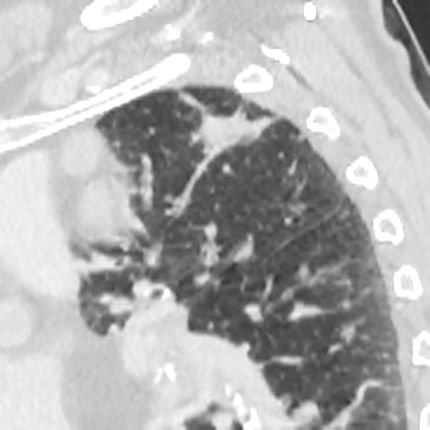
CT of the chest, sagittal reformatted image, magnified, lung window settings.
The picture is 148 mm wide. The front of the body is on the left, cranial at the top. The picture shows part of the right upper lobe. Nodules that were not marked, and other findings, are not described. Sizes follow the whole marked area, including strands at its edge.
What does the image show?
Solid pulmonary nodule in the right upper lobe, about 2.8 x 1.6 cm.
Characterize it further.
It is dense throughout, with no ground-glass part.